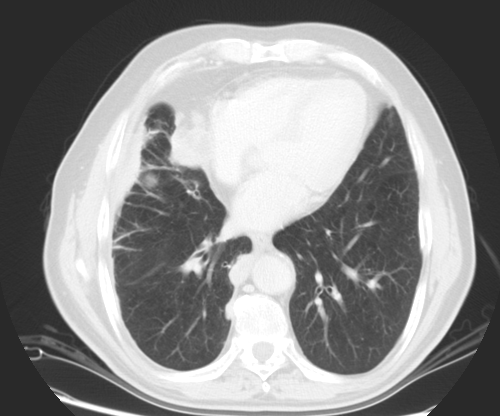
CT of the lungs with intravenous contrast, whole-chest slice followed by magnified views.
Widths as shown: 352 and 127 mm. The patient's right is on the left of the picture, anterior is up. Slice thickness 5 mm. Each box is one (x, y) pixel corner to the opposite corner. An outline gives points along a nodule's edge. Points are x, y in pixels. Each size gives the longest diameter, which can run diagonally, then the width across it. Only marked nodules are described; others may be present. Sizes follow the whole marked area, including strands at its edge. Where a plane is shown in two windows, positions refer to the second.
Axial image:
This slice shows at least three lesions. (1) 89 by 21 mm elongated, band-like lesion in the right lung, anteriorly, outline 147,112 136,124 111,186 109,232 114,228 128,193 140,173 143,146 154,137 159,130 147,128 145,125 145,121 148,118. (2) 44 by 30 mm group of merging nodules or irregular mass in the right lung, anterior, within (168, 112) to (206, 169). (3) Elongated opacity, 50 by 15 mm, in the basal zone of the right lung, outline 252,254 240,254 230,265 228,280 231,286 231,296 226,305 226,319 229,319 235,296 250,272 253,260.
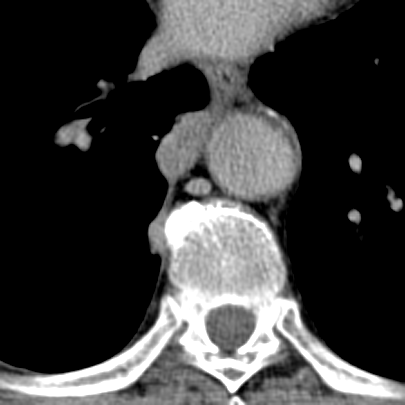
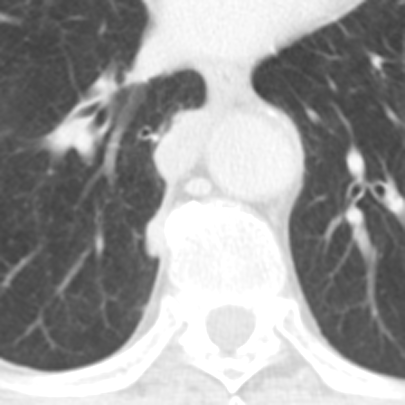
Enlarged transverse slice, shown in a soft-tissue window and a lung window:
This slice shows an elongated, band-like lesion of about 50 by 15 mm in the right basal zone. It is of uniform soft-tissue density and hides the vessels within it. It is of soft-tissue attenuation, about 50 HU. Outline: 206,110 195,108 173,114 152,147 159,204 148,224 148,256 156,255 169,205 203,149 209,124.
Impression: Multiple pulmonary lesions in the right lung.